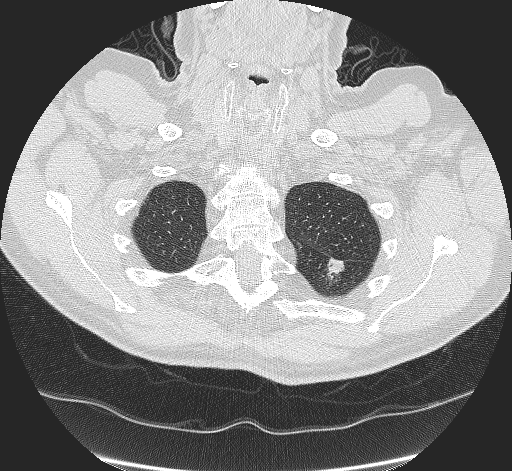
Chest CT, series of three axial images, cranial to caudal, lung window.
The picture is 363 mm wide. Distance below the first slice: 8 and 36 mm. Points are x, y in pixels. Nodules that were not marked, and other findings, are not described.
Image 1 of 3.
A solid pulmonary nodule is seen in the left lung, away from the chest wall; it measures about 1.2 x 1.0 cm on this slice. It is of uniform soft-tissue density and hides the vessels within it. Location on the image: (338, 266).
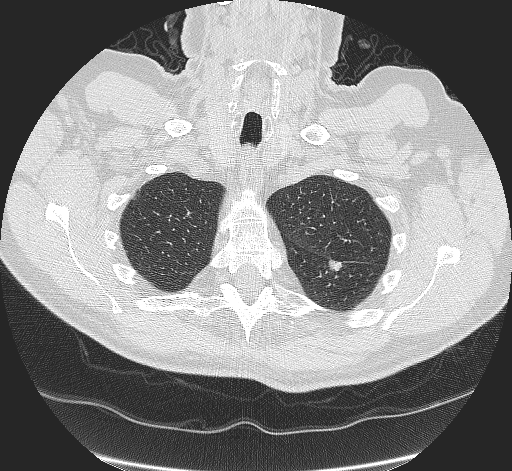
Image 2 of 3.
At this level it is about 1.0 x 0.6 cm. This slice passes near its lower edge. It lies at (337, 266).
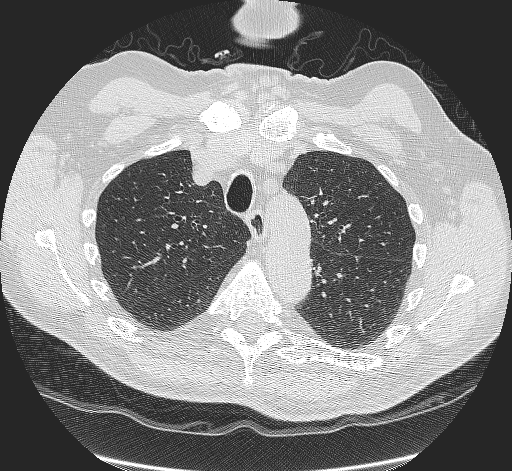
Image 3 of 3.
No nodule is marked on this slice.
Impression: Solid pulmonary nodule in the left lung. It has a volume of about 800 mm³ and a craniocaudal extent of 11 mm.